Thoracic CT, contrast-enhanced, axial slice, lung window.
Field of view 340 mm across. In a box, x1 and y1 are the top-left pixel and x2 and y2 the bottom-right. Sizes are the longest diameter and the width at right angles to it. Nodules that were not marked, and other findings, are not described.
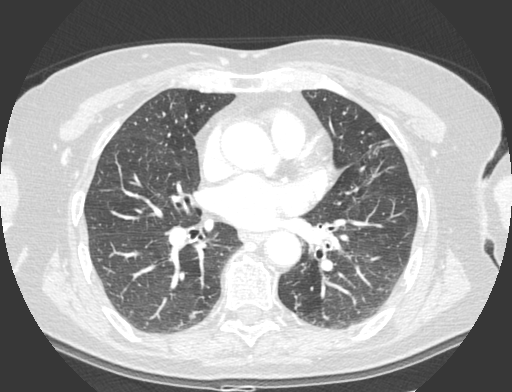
There is a nodule in the right lung, posteriorly, close to the pleura, measuring about 5 mm. It lies within x1=189 y1=315 x2=195 y2=319.